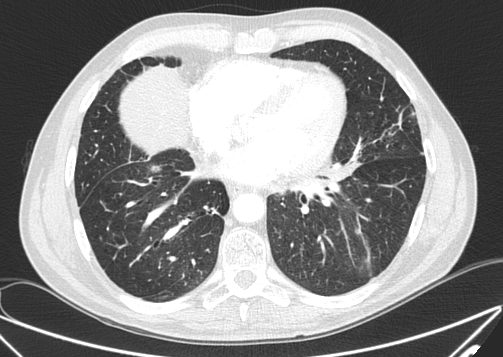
CT of the lungs with intravenous contrast, an overview slice, then enlarged views.
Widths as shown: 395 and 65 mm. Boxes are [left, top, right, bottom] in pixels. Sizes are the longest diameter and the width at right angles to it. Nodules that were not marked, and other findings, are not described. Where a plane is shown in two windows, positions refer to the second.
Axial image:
There is a nodule in the right lower lung, away from the chest wall, measuring about 9 x 6 mm. Its bounding box is [151, 166, 162, 173].
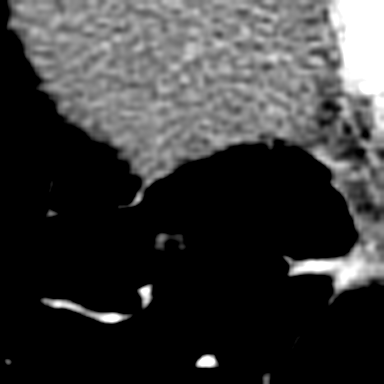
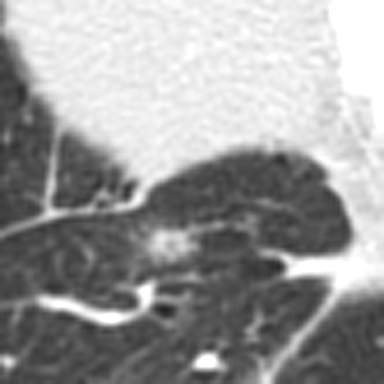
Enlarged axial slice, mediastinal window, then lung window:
Oval nodule in the lung, away from the chest wall, about 9 x 6 mm. Position: [150, 231, 201, 267].
Conclusion: Nodule in the right lower zone, up to 9 mm on these images.